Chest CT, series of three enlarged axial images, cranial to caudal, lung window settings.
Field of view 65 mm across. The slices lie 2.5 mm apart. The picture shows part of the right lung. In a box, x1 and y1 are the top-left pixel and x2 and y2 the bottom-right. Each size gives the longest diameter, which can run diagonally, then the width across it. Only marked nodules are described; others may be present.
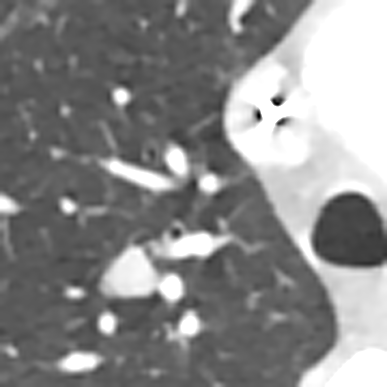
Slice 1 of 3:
This slice shows a solid nodule of about 10 by 9 mm in the right lung. It lies within x1=105 y1=249 x2=158 y2=296.
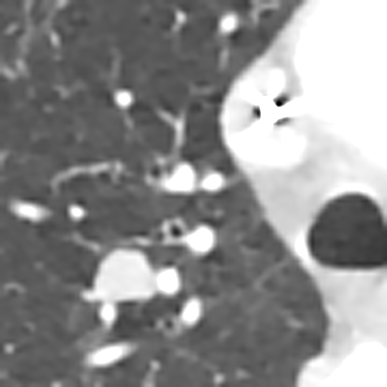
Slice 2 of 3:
It measures about 10 by 8 mm on this slice. It is dense throughout, with no ground-glass part. Location on the image: x1=95 y1=251 x2=154 y2=296.
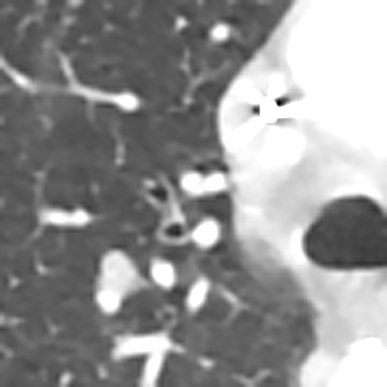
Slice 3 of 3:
At this level it is about 8 mm. It lies within x1=99 y1=254 x2=141 y2=300.
Impression: Solid nodule in the right lung, up to 10 mm on these images.